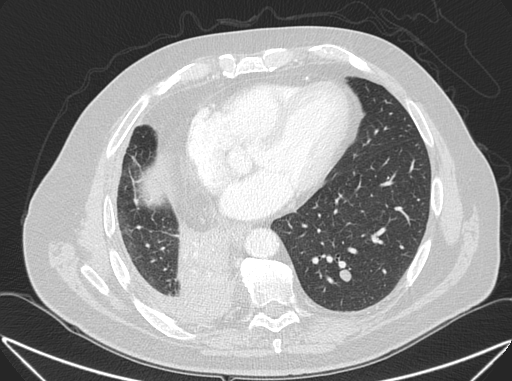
Chest CT with intravenous contrast, axial slice, lung window.
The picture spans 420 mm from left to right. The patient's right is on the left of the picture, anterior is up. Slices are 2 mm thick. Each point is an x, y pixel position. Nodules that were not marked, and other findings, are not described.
Findings: There is a solid pulmonary nodule in the left basal zone, posterior, away from the chest wall, measuring about 1.1 x 0.9 cm. It is of uniform soft-tissue density and hides the vessels within it. It lies at (345, 275).
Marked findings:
1.1 cm solid pulmonary nodule in the basal zone of the left lung.